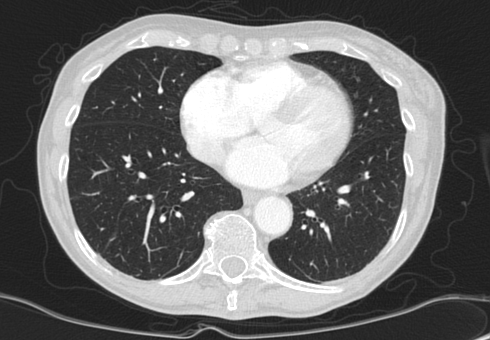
Thoracic CT with intravenous contrast, series of seven axial images, cranial to caudal, lung window settings.
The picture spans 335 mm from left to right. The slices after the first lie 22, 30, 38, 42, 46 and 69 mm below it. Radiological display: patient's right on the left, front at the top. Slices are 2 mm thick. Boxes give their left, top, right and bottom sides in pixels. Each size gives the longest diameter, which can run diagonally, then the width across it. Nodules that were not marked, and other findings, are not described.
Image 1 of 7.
No nodule is marked on this slice.
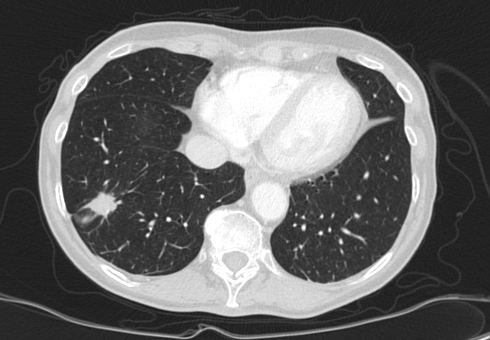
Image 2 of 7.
There is a solid nodule in the right lower lobe, measuring about 2.0 x 1.6 cm. It lies within left=87, top=194, right=115, bottom=216.
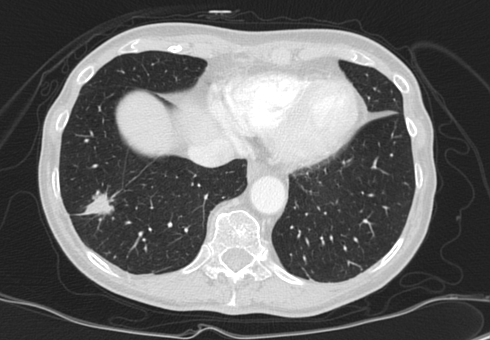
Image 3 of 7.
About 2.1 x 1.4 cm here. Position: left=83, top=194, right=113, bottom=214.
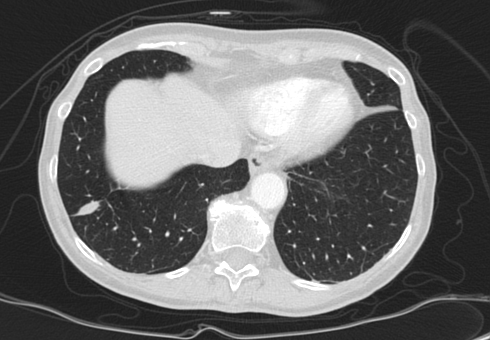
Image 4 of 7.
At this level it is about 1.8 x 0.7 cm. Position: left=77, top=201, right=99, bottom=214.
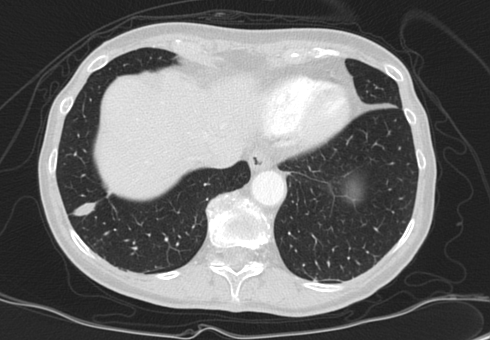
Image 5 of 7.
About 1.7 x 0.8 cm here. It lies within left=74, top=203, right=95, bottom=215.
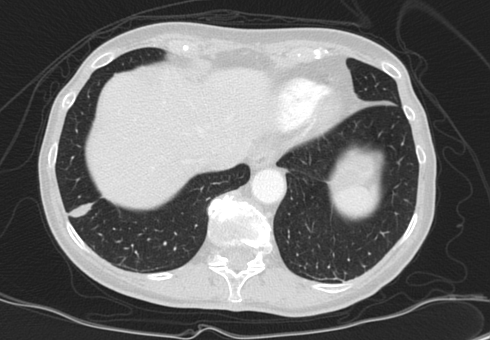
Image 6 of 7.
It measures about 1.8 x 0.7 cm on this slice. Position: left=69, top=204, right=92, bottom=217.
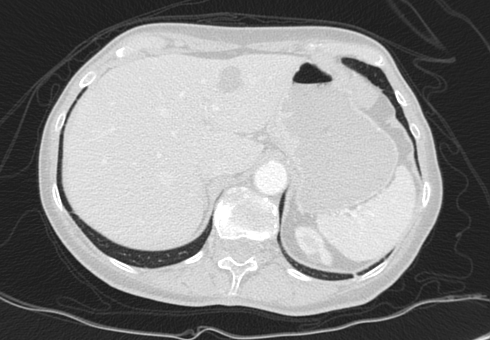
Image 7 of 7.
No nodule is marked on this slice.
Summary: Solid nodule in the right lower lobe, up to 2.1 cm on these images.